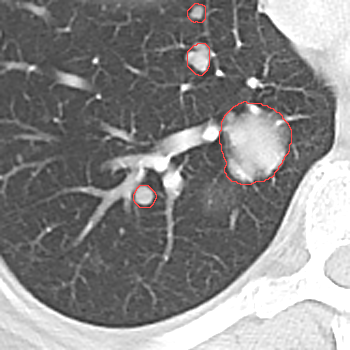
Thoracic CT, targeted axial slice, lung window settings.
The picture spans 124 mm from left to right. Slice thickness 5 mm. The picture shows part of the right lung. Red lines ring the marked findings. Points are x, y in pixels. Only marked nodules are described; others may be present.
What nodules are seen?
There are four pulmonary nodules on this slice. (1) 7 mm nodule in the right lung, surrounded by aerated lung, at (144, 197). (2) Nodule, 6 mm, in the right lung, away from the chest wall, at (197, 13). (3) 10 by 7 mm nodule in the right lung, surrounded by aerated lung, at (198, 57). (4) Solid nodule, 28 by 25 mm, in the right lung, at (254, 138).